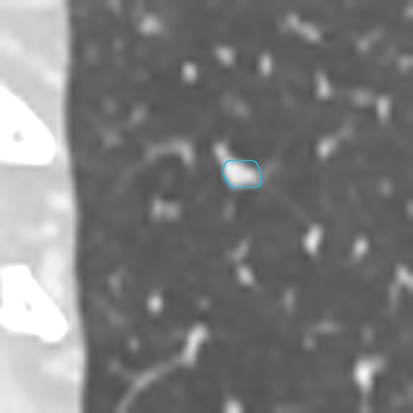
CT of the lungs, coronal reformatted image, magnified, lung window settings.
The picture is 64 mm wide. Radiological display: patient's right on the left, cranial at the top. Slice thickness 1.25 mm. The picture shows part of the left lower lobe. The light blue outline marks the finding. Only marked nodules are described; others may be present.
On this image: This plane shows a nodule of about 6 mm in the left lower lobe.